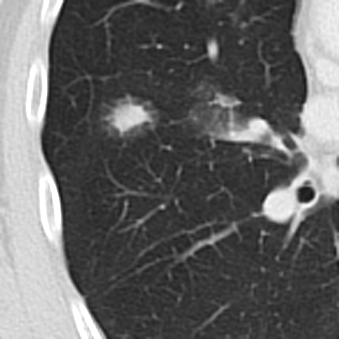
CT of the chest, transverse slice, magnified, lung window.
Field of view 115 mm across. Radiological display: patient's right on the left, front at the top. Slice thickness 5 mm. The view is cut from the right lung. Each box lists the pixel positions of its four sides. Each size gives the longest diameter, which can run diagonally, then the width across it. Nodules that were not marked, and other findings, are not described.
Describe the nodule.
Nodule in the right lung, about 14 x 12 mm.
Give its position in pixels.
Position: left=111, top=104, right=153, bottom=137.